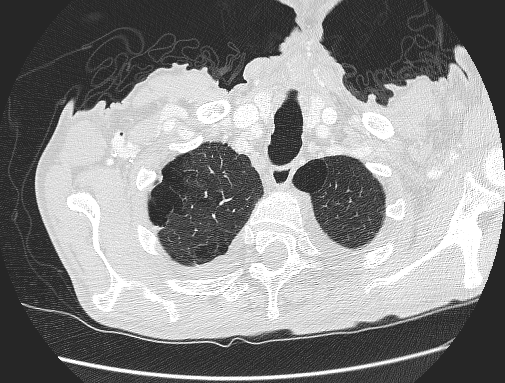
Chest CT with intravenous contrast, seven axial slices from top to bottom, lung window settings.
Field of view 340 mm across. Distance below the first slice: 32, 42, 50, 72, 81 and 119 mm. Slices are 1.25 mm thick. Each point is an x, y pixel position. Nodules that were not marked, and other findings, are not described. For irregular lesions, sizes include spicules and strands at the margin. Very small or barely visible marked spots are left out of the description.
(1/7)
No marked nodule on this slice.
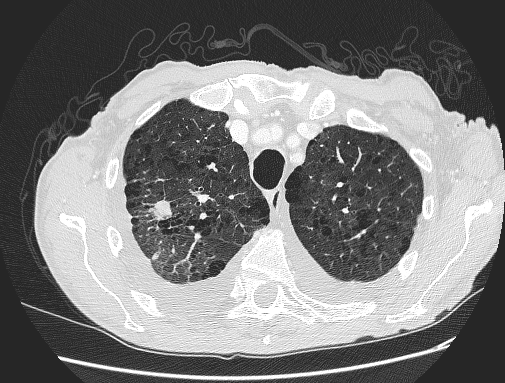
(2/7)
A lesion is seen in the right upper lobe; it measures about 4 x 2 mm on this slice. Location on the image: (157, 227).
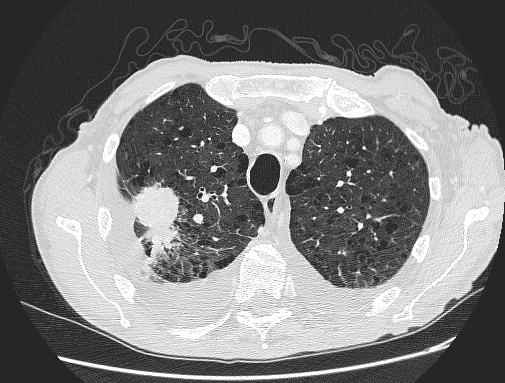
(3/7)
A solid mass is seen in the right upper lobe; it measures about 58 x 34 mm on this slice. It lies at (155, 208).
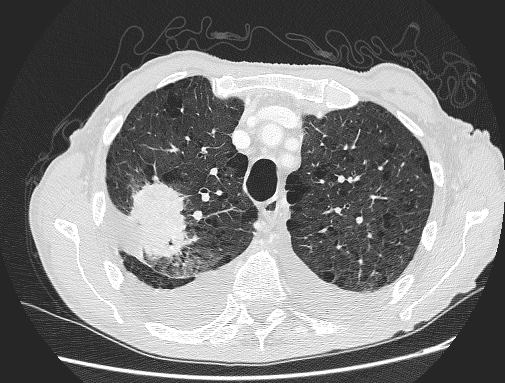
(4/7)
A solid mass is seen in the right upper lobe; it measures about 57 x 45 mm on this slice. It lies at (158, 211).
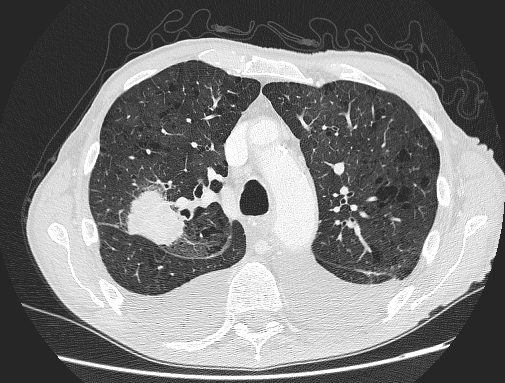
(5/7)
Solid mass in the right upper lobe, about 41 x 35 mm. It lies at (151, 217).
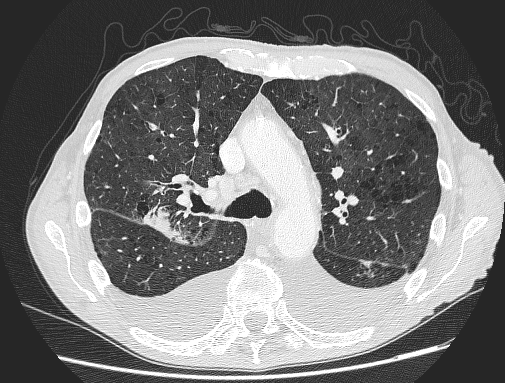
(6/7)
There are two pulmonary lesions on this slice. (1) 35 x 15 mm solid mass in the right upper lobe, at (161, 222). (2) 9 x 5 mm solid nodule in the left lung, posterior, at (367, 264).
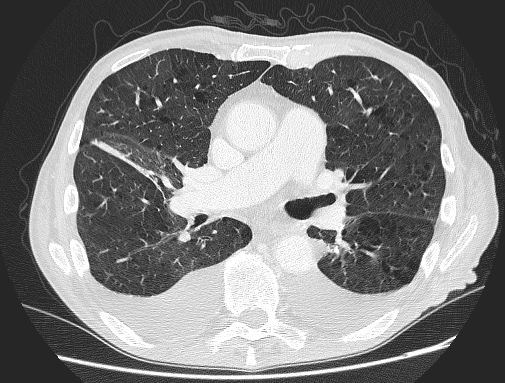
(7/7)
No nodule is marked on this slice.
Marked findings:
Three lesions are seen on these slices in both lungs.